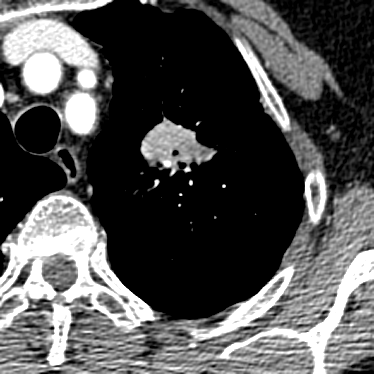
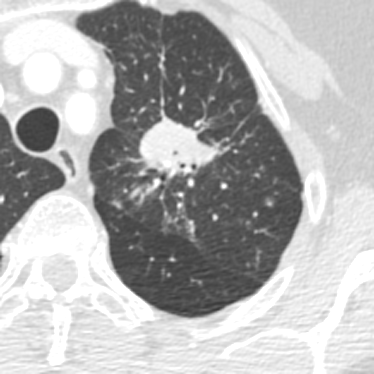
CT of the chest, several views of one mass.
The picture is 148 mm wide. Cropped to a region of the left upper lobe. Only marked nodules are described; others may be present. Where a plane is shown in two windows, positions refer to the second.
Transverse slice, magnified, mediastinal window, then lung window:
There is a solid mass in the left upper lobe, away from the chest wall, measuring about 31 by 21 mm. It is dense throughout, with no ground-glass part. On the soft-tissue window it remains visible, about 100 HU.
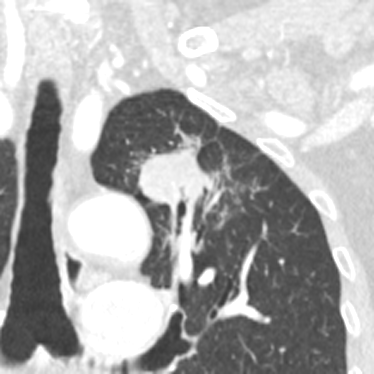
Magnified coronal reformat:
This plane shows a solid mass of about 29 by 24 mm in the left upper lobe.
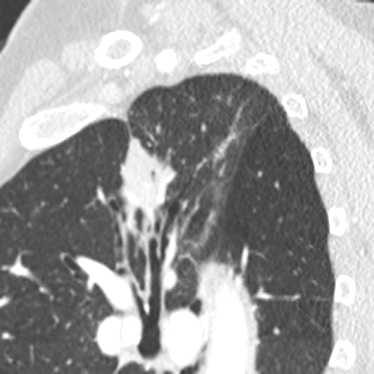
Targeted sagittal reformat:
Solid mass in the left upper lobe, about 25 by 18 mm.
Conclusion: Solid mass in the left upper lobe. It measures 31 by 21 mm on its widest slice and 24 mm from top to bottom, volume about 6.1 mL.